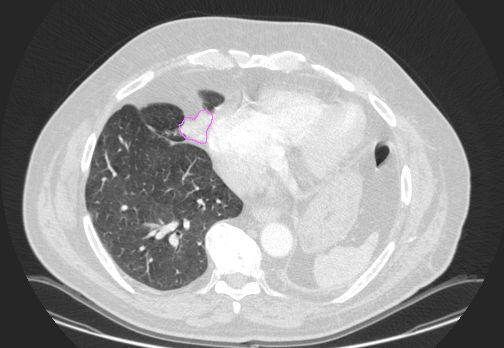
CT of the chest, axial slice, lung window.
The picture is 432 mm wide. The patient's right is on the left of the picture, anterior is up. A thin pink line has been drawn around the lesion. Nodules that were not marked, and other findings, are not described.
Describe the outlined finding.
A solid lung mass is seen in the lung, anterior; it measures about 30 x 26 mm on this slice.